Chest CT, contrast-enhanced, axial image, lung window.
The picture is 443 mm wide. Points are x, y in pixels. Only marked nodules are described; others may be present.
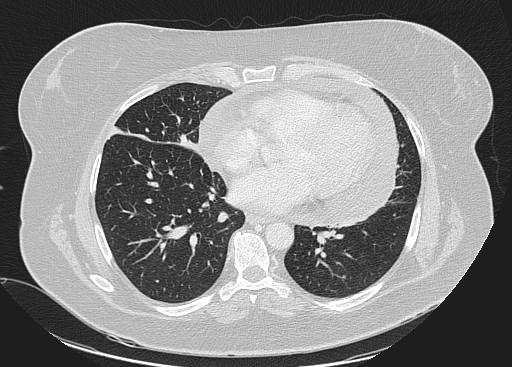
FINDINGS: A nodule is seen in the left lower lung, posterior; it measures about 5 mm on this slice. Position: (344, 277).
Impression: Nodule in the lower zone of the left lung, 5 mm.